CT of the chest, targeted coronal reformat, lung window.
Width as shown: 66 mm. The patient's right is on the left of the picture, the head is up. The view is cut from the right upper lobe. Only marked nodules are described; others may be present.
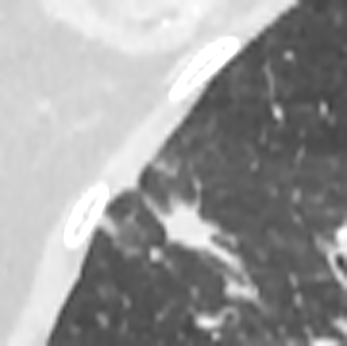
This plane shows a solid lesion of about 1.1 x 0.7 cm in the right upper lobe. It is of uniform soft-tissue density and hides the vessels within it.